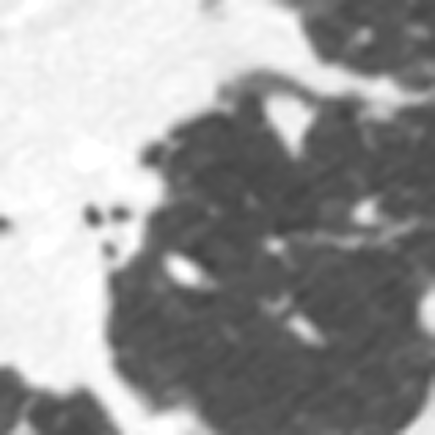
CT of the lungs, magnified axial image, lung window.
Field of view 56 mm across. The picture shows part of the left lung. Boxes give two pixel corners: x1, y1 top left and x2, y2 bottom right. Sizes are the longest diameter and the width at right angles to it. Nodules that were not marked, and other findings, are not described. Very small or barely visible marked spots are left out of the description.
FINDINGS: A solid lung nodule is seen in the left lung; it measures about 0.7 x 0.5 cm on this slice. It lies within x1=275 y1=99 x2=313 y2=148.